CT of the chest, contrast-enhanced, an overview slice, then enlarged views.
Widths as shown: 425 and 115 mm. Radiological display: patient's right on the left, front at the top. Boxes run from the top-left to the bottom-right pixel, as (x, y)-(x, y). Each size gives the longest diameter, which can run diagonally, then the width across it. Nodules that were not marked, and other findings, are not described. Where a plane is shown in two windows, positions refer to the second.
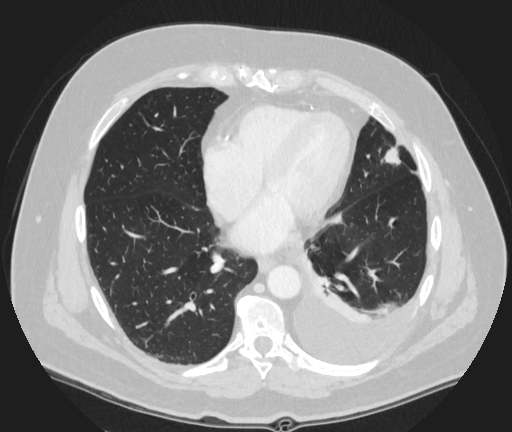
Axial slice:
A solid nodule is seen in the left lower lung, anteriorly; it measures about 1.9 x 1.6 cm on this slice. Location on the image: (381, 147)-(401, 165).
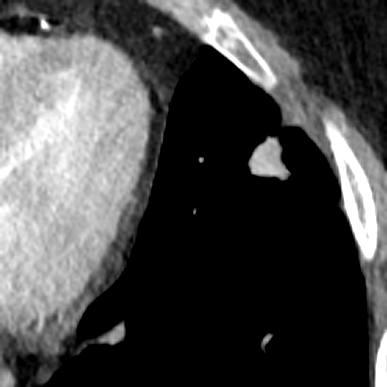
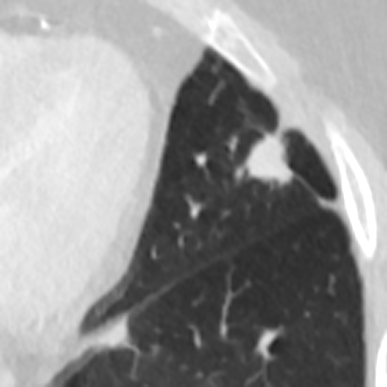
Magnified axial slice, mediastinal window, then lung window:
Solid nodule in the lung, about 1.9 x 1.6 cm. On the soft-tissue window it remains visible, about 40 HU. Its bounding box is (237, 134)-(294, 186).
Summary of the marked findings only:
Solid nodule in the left lower lung, up to 1.9 cm on these images.